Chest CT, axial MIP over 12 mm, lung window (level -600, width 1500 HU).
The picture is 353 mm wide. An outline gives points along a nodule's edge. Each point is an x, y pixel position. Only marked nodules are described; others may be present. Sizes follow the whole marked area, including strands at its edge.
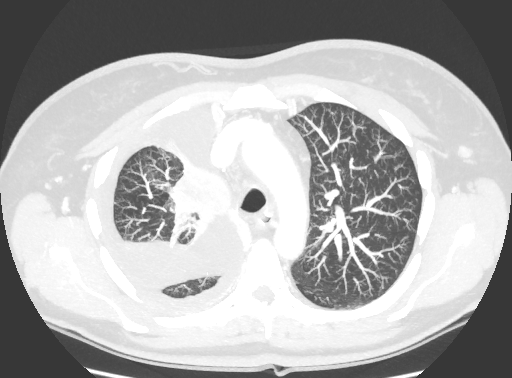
Irregularly shaped solid mass in the right upper lobe, about 58 by 41 mm. Its outline runs through 180,157 185,176 170,194 180,222 193,219 195,212 200,218 193,224 198,238 213,217 224,214 230,219 232,200 220,176 194,167 187,158.